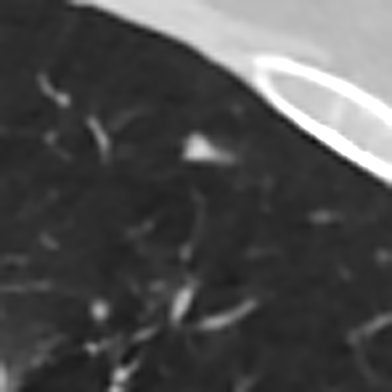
CT of the chest, magnified axial slice, lung window.
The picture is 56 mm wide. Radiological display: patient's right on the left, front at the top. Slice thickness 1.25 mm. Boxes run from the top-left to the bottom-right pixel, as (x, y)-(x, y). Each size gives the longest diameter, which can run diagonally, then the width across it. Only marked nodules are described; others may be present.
There is a nodule in the lung, measuring about 5 by 3 mm. Location on the image: (188, 140)-(221, 163).